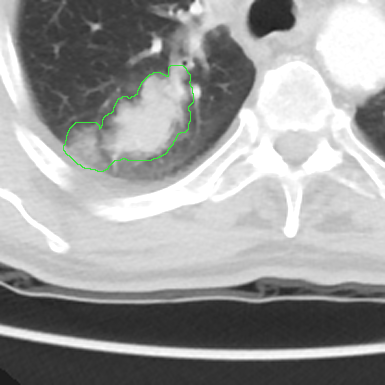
CT of the chest, axial image, magnified, lung window (level -450, width 1500 HU).
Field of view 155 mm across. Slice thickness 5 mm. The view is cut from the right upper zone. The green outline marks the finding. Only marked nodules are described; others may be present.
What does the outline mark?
Irregular solid mass in the right upper zone, against the costal pleura, about 5.8 x 2.9 cm.
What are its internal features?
It is dense throughout, with no ground-glass part.